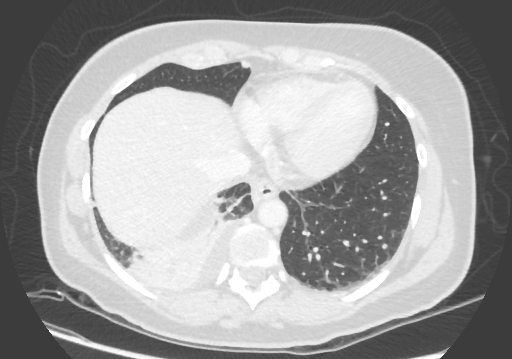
CT of the lungs, axial slice, lung window.
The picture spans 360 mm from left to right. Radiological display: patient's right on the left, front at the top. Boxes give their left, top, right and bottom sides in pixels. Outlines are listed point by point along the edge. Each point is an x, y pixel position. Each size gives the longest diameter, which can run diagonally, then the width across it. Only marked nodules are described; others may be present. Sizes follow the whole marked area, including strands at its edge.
Description: At least two lesions are seen on this slice. (1) Irregular mass or group of merging nodules, 83 by 42 mm, in the right lung, posterior, outline (235, 220) (225, 222) (227, 213) (216, 211) (200, 233) (140, 251) (144, 257) (139, 260) (134, 253) (127, 268) (150, 286) (180, 292) (197, 280) (220, 233). (2) Nodule, 4 mm, in the left lung, posteriorly, close to the pleura, within left=382, top=245, right=388, bottom=249.
Impression: Multiple pulmonary lesions in both lungs, up to 83 mm here.